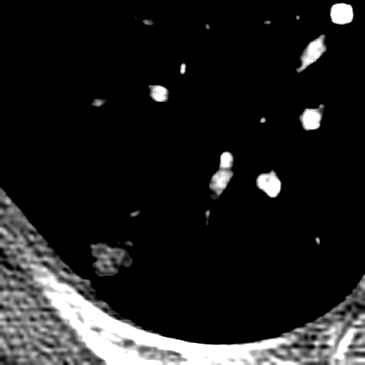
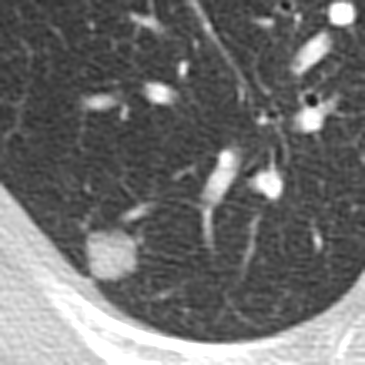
CT of the chest, magnified transverse slice, shown in a soft-tissue window and a lung window.
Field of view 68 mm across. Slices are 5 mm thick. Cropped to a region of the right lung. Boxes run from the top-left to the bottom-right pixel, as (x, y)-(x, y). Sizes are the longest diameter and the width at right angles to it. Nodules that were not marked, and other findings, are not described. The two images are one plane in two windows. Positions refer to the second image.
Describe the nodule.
A rounded solid nodule is seen in the right lung; it measures about 11 x 10 mm on this slice.
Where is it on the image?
It lies within (87, 231)-(138, 284).